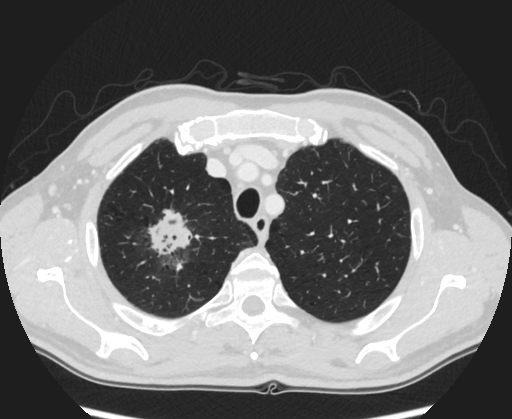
CT of the lungs, axial image, lung window settings.
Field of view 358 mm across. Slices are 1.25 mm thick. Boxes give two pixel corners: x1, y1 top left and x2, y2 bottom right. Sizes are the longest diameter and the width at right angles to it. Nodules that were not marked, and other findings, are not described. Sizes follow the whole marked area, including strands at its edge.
FINDINGS: This slice shows a mass of about 31 by 29 mm in the right apical zone. Position: x1=150 y1=210 x2=190 y2=252.